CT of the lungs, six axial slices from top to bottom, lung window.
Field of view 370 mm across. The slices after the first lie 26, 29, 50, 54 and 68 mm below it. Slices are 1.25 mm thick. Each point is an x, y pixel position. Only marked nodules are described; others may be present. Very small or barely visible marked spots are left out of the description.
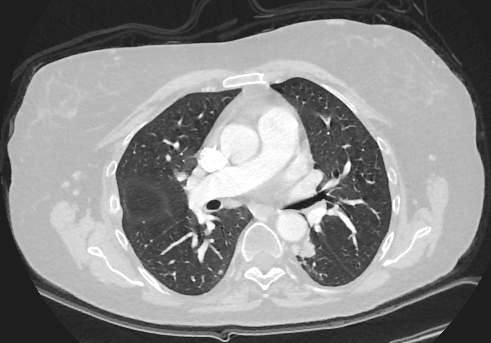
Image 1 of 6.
At least two nodules are seen on this slice. (1) 0.5 x 0.4 cm lung nodule in the right mid lung, posterior, abutting the mediastinal or hilar structures, at (221, 272). (2) Solid lung nodule, 1.8 x 1.2 cm, in the left mid zone, posterior, abutting the mediastinal or hilar structures, at (308, 251).
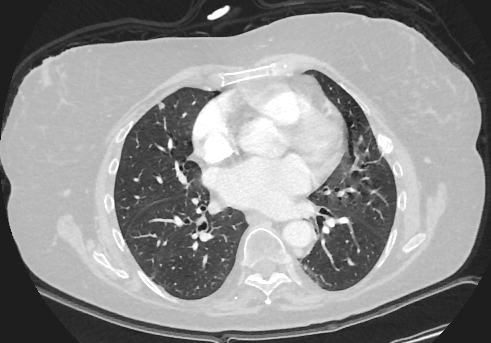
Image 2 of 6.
Lung nodule in the right lower lung, anteriorly, in contact with the chest wall pleura, about 0.6 x 0.5 cm. It lies at (162, 106).
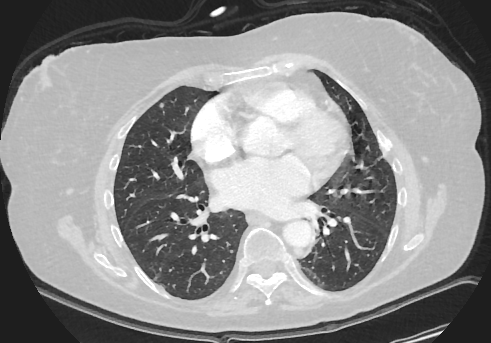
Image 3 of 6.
A lung nodule is seen in the right lower zone, anterior; it measures about 0.4 x 0.4 cm on this slice. Location on the image: (162, 105).
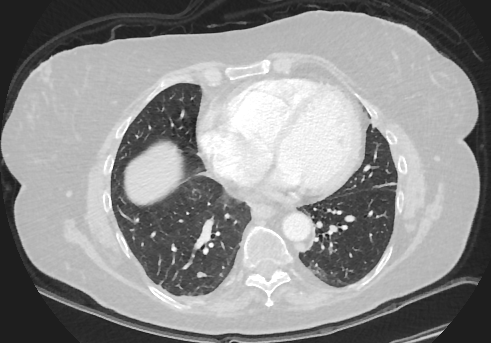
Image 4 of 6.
There is a lung nodule in the right lower zone, posteriorly, measuring about 0.8 x 0.5 cm. It lies at (200, 274).
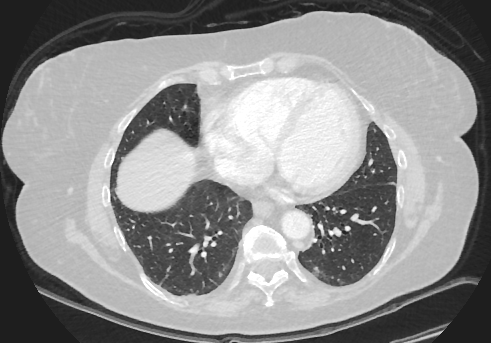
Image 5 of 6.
Two nodules are seen on this slice. (1) 0.4 x 0.3 cm lung nodule in the right lower zone, posteriorly, at (221, 274). (2) 0.6 x 0.4 cm lung nodule in the left lower lung, posteriorly, at (316, 270).
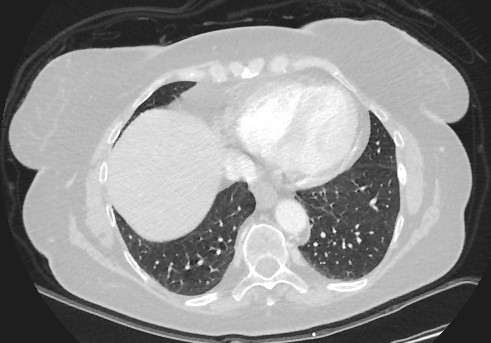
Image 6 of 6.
There is a lung nodule in the right lower zone, posterior, subpleural, measuring about 0.4 x 0.3 cm. Location on the image: (208, 282).
Impression: These slices show multiple nodules in both lungs.